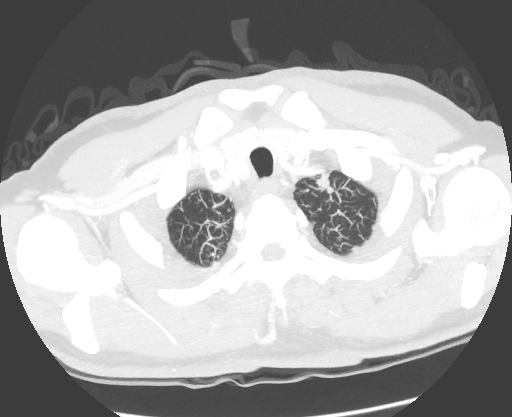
CT of the chest, contrast-enhanced, axial MIP over 11 mm, lung window settings.
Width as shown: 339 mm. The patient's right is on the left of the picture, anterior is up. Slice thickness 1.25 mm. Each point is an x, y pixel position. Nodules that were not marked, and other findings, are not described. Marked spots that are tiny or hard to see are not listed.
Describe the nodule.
Solid nodule in the left apical lung, about 1.5 x 1.0 cm.
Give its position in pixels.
It lies at (323, 181).